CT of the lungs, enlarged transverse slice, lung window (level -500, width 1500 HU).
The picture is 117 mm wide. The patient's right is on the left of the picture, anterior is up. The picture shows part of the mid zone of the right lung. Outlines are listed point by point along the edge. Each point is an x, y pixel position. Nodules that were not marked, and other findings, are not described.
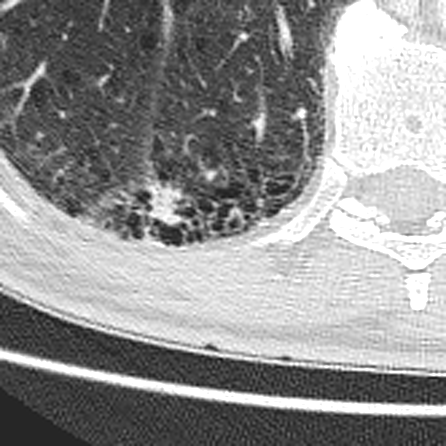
There is a solid nodule in the right mid zone, measuring about 1.5 x 1.0 cm. Its edge follows (152, 180) (151, 216) (164, 227) (181, 227) (187, 218) (182, 195) (175, 188).